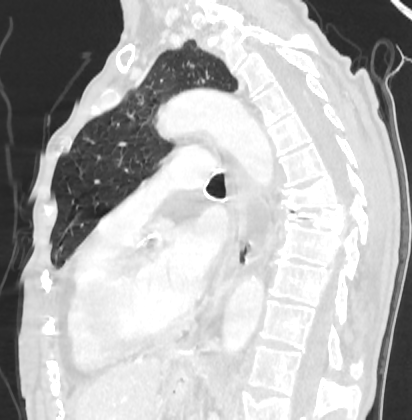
CT of the chest, sagittal reformatted image, lung window settings.
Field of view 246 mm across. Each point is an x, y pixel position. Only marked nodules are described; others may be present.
There is a lung nodule, measuring about 3 mm. Position: (191, 66).